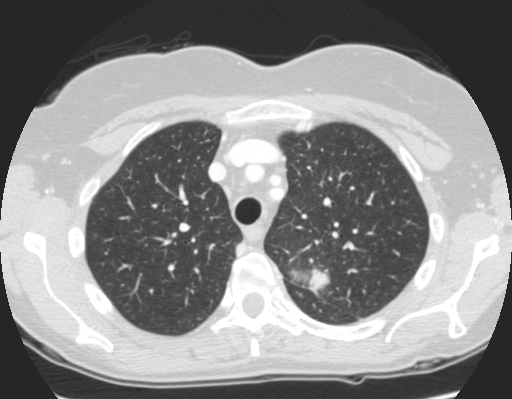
CT of the chest, contrast-enhanced, axial image through the upper lungs, lung window settings.
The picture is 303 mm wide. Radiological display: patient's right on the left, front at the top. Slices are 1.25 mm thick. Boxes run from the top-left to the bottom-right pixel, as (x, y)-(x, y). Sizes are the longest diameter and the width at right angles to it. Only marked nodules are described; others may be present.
There is a solid lung mass in the upper zone of the left lung, posteriorly, measuring about 26 x 16 mm. This slice passes near its lower edge. Location on the image: (289, 268)-(331, 294).